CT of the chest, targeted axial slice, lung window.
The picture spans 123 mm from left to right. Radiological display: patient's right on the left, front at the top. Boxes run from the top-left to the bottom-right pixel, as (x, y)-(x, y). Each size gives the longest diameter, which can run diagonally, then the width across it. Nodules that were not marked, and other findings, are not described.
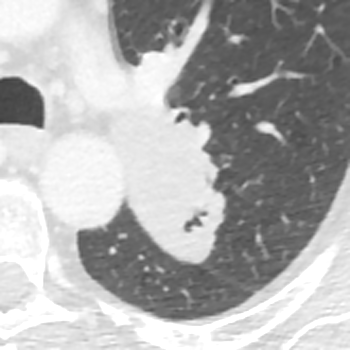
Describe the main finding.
This slice shows a solid mass of about 58 by 33 mm in the lung, against the mediastinum or hilum.
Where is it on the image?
Its bounding box is (112, 107)-(224, 262).
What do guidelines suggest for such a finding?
A lung mass over 3 cm is treated as cancer until proven otherwise and usually needs PET/CT and tissue sampling.